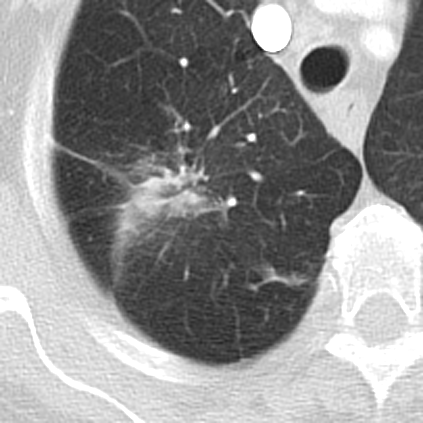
CT of the chest, series of five magnified axial images, cranial to caudal, lung window.
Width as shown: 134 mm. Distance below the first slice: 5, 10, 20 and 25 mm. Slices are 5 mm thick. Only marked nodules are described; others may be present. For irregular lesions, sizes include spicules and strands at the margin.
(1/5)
This slice shows a solid mass of about 33 by 18 mm in the lung.
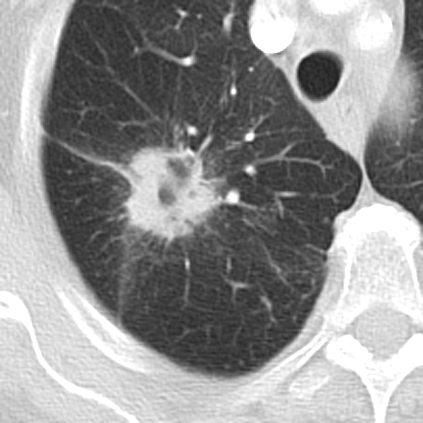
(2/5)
There is a solid mass in the lung, away from the chest wall, measuring about 31 by 29 mm.
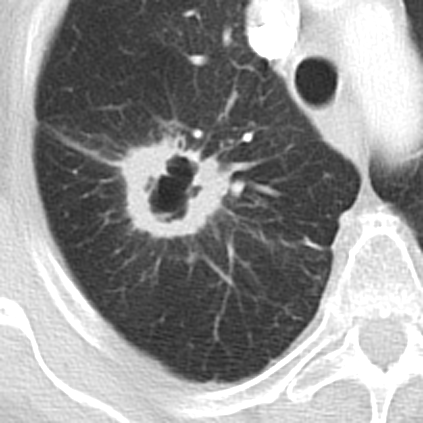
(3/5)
This slice shows a solid mass of about 35 by 33 mm in the lung.
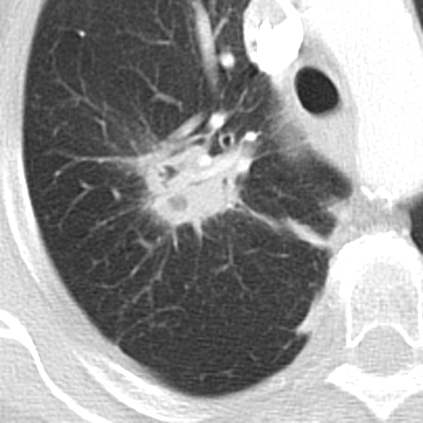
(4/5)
There is a solid mass in the lung, measuring about 32 by 26 mm.
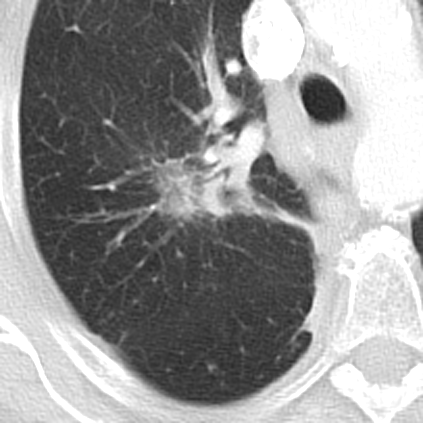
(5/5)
Solid mass in the lung, about 20 by 16 mm.
Impression: Solid mass in the lung, up to 35 mm on these images.